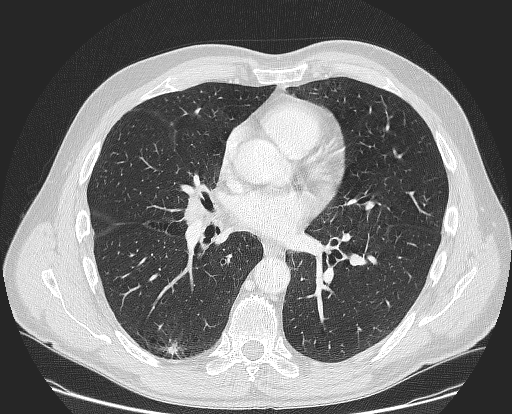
CT of the lungs, contrast-enhanced, transverse slice, lung window.
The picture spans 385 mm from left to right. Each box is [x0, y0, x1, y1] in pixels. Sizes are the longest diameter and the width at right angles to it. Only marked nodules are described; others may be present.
On this image: There is a solid pulmonary nodule in the right lung, posterior, measuring about 10 by 8 mm. Its bounding box is [167, 343, 178, 355].